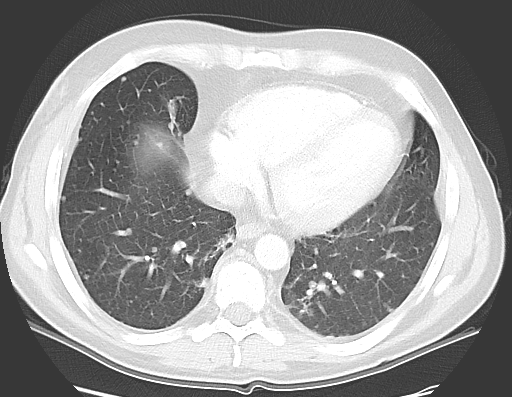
CT of the lungs with intravenous contrast, axial image, lung window settings.
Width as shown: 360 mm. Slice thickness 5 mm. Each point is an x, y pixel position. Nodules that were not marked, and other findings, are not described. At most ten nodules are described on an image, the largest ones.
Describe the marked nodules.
11 nodules are seen on this slice. (1) 6 x 4 mm nodule in the lower zone of the right lung, in contact with the chest wall pleura, at (64, 199). (2) 5 mm nodule in the right lower lung, posterior, at (85, 277). (3) 5 mm nodule in the lower zone of the right lung, anteriorly, at (124, 79). (4) 6 x 4 mm nodule in the lower zone of the right lung, away from the chest wall, at (129, 231). (5) Nodule, 5 x 3 mm, in the lower zone of the right lung, away from the chest wall, at (135, 142). (6) 5 mm nodule in the right lower lung, away from the chest wall, at (154, 249). (7) 6 x 4 mm nodule in the right lower zone, at (189, 192). (8) 9 x 6 mm nodule in the right lower zone, posteriorly, at (205, 283). (9) 16 x 8 mm nodule in the lower zone of the right lung, at (230, 239). (10) Nodule, 6 mm, in the left lower lung, posterior, surrounded by aerated lung, at (313, 285).